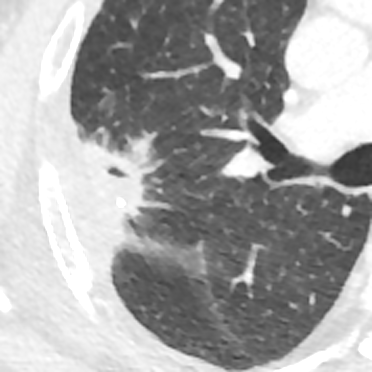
CT of the lungs, targeted axial slice, lung window.
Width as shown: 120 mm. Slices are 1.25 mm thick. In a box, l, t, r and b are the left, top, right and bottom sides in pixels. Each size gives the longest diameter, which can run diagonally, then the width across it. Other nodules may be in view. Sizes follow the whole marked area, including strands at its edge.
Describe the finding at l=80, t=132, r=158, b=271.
Irregularly shaped solid mass in the lung, against the costal pleura, about 47 by 31 mm.